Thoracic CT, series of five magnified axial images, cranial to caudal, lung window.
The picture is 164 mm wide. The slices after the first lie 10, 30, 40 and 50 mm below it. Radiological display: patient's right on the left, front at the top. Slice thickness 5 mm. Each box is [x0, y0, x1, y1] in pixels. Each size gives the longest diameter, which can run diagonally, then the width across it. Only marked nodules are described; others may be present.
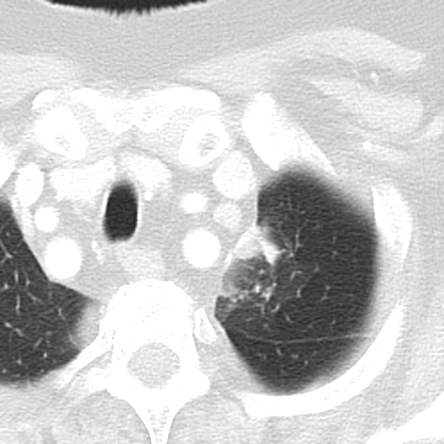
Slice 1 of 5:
There is a solid mass in the lung, measuring about 1.4 x 0.8 cm. It lies within [237, 227, 259, 259].
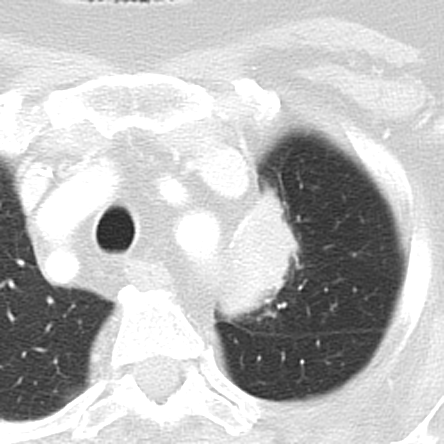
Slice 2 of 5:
It measures about 5.0 x 2.3 cm on this slice. Location on the image: [221, 191, 297, 318].
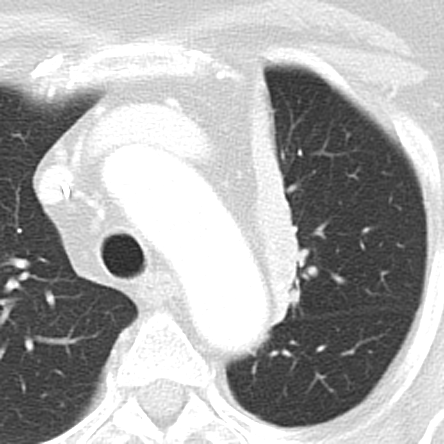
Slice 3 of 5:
At this level it is about 9.0 x 1.5 cm. Position: [253, 79, 299, 322].
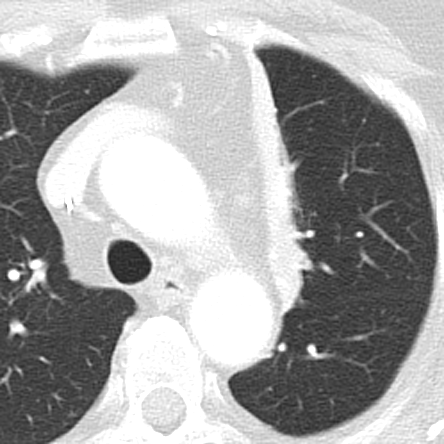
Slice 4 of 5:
At this level it is about 9.8 x 1.3 cm. It is of uniform soft-tissue density and hides the vessels within it. Its bounding box is [250, 49, 302, 313].
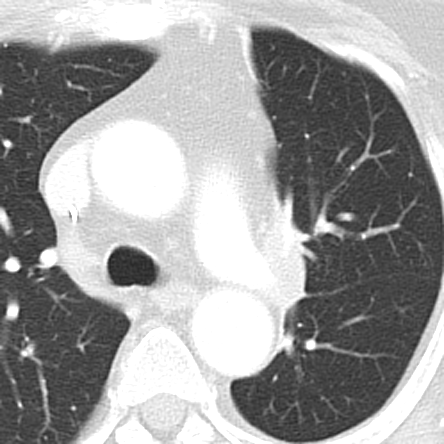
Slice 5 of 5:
The mass measures about 3.5 x 1.4 cm here. Its bounding box is [266, 208, 302, 302].
Conclusion: Solid mass in the lung, up to 9.8 cm on these images.